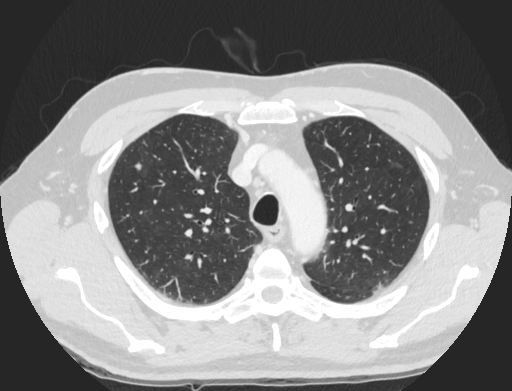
CT of the lungs, contrast-enhanced, series of six axial images, cranial to caudal, lung window (level -500, width 1500 HU).
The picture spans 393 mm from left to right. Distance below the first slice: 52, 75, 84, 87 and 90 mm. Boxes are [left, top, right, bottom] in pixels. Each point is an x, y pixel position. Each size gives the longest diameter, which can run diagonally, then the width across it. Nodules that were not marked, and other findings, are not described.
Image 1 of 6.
There is a nodule in the right upper lobe, anteriorly, measuring about 3 mm. It is larger on the slices below. Position: (138, 166).
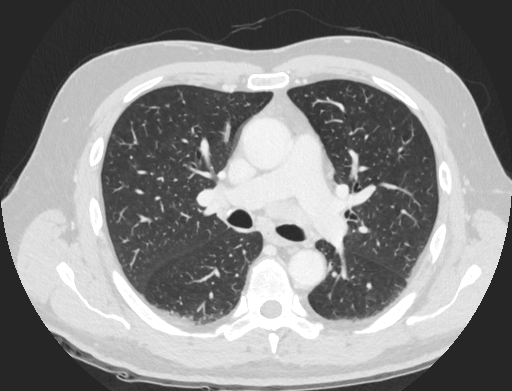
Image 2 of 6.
No marked nodule on this slice.
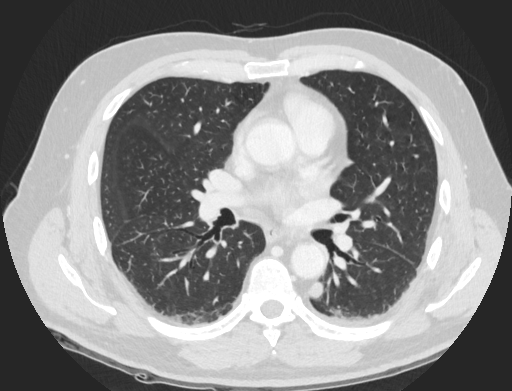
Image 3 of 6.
Solid nodule in the mid zone of the left lung, posteriorly, about 12 by 11 mm. Its bounding box is [309, 283, 323, 298].
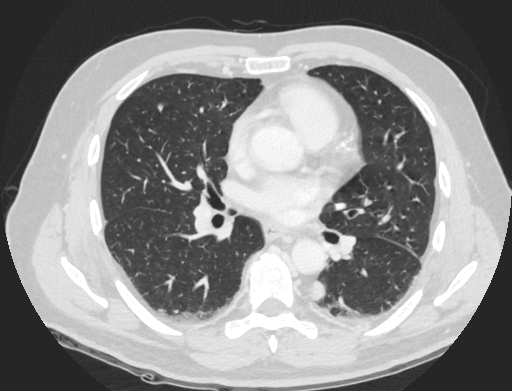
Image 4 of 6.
This slice shows a solid nodule of about 14 by 10 mm in the left mid lung, posterior, abutting the mediastinal or hilar structures. Position: [312, 281, 324, 299].
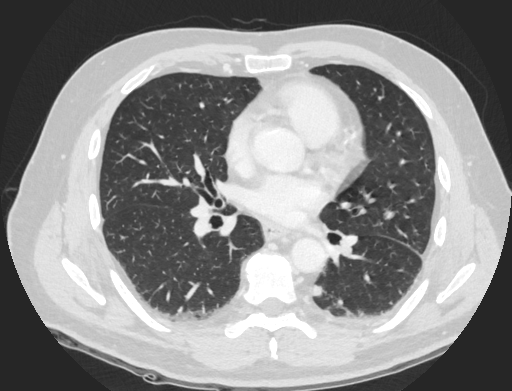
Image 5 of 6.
There is a solid nodule in the left mid zone, posterior, measuring about 8 mm. It is larger on the slices above. Location on the image: [312, 285, 321, 295].
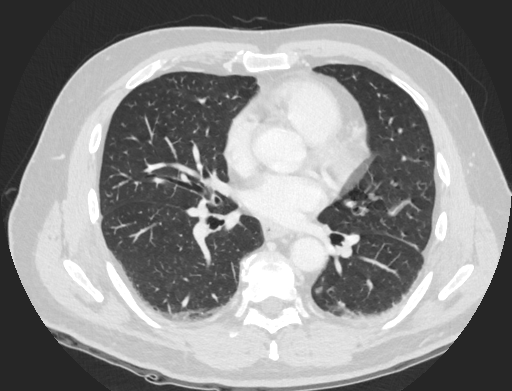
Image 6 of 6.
Solid nodule in the mid zone of the left lung, posterior, about 5 mm. It is larger on the slices above. It lies at (318, 291).
Conclusion: These slices show two nodules, one in each lung.